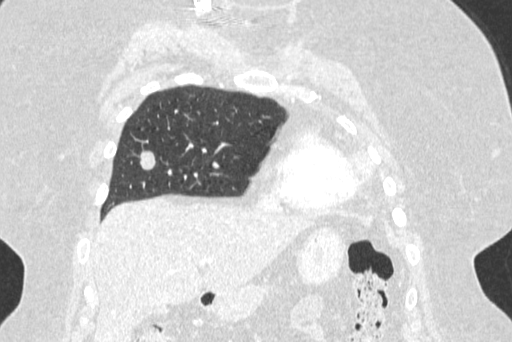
CT of the chest, contrast-enhanced, coronal reformatted image, lung window.
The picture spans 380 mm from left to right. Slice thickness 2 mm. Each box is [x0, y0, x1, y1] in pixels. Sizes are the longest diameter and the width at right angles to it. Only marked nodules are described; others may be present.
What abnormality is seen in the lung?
Solid lung nodule in the right lung, about 1.6 x 1.2 cm.
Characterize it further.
It is dense throughout, with no ground-glass part.
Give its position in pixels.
Its bounding box is [140, 151, 155, 170].